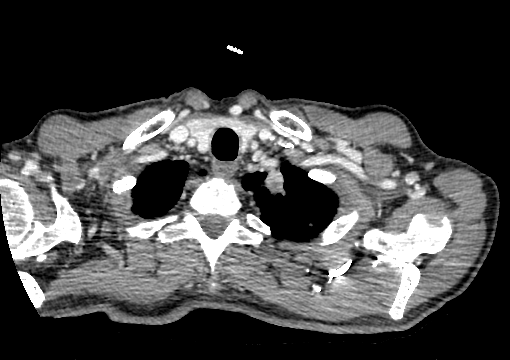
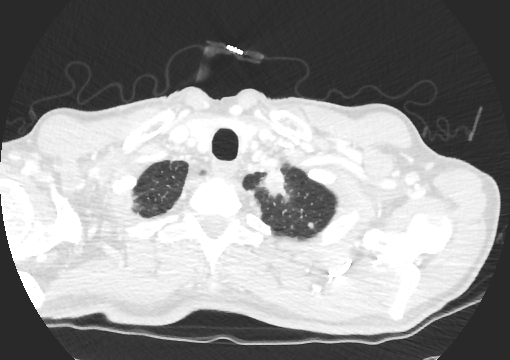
CT of the lungs with intravenous contrast, axial slice, mediastinal window, then lung window.
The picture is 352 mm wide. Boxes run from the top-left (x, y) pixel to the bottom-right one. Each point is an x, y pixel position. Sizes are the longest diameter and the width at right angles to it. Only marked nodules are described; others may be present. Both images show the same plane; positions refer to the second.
- Findings: There are two pulmonary nodules on this slice. (1) Solid lung nodule, 2.1 x 2.0 cm, in the left apical lung, against the mediastinum or hilum, within (259, 170) to (286, 197). (2) 0.5 x 0.4 cm lung nodule in the left apical zone, at (310, 225).
- Impression: Multiple pulmonary nodules in the left lung, up to 2.1 cm here.